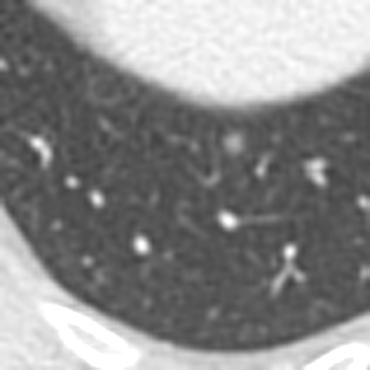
Chest CT, transverse slice, magnified, lung window.
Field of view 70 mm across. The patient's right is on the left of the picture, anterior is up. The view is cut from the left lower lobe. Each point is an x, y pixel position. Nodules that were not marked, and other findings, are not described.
Description: A nodule is seen in the left lower lobe; it measures about 4 mm on this slice. Position: (237, 145).